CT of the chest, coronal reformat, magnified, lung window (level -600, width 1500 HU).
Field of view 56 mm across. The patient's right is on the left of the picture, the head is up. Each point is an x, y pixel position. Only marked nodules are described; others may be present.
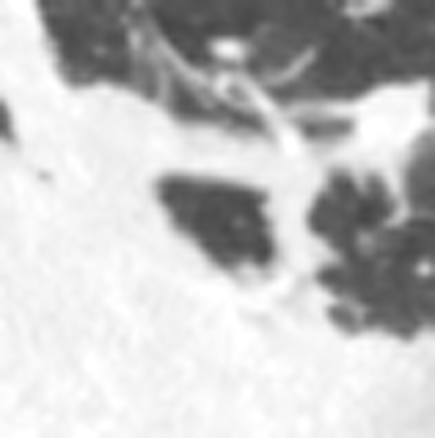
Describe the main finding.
Solid nodule in the lung, about 0.8 x 0.8 cm.
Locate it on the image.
Position: (292, 207).